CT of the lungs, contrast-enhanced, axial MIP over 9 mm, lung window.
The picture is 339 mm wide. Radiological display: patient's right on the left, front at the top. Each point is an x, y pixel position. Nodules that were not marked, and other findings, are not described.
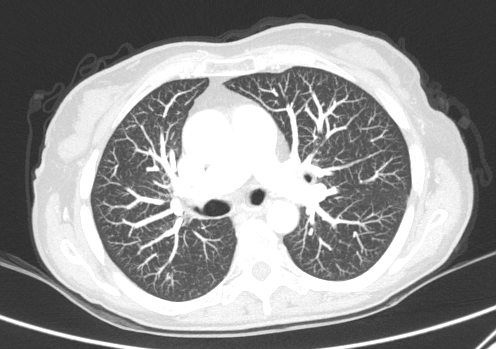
A lung nodule is seen in the right mid lung, posteriorly; it measures about 0.5 x 0.4 cm on this projection. Location on the image: (168, 277).